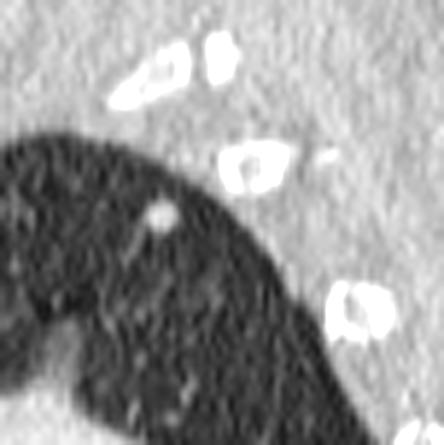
CT of the chest, magnified sagittal reconstruction, lung window.
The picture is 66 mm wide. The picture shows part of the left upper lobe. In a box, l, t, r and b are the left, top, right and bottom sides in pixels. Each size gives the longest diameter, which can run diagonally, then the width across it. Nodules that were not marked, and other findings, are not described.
FINDINGS: Nodule in the left upper lobe, about 7 mm. Position: l=139, t=196, r=182, b=235.
Conclusion: Left upper lobe: nodule, 7 mm.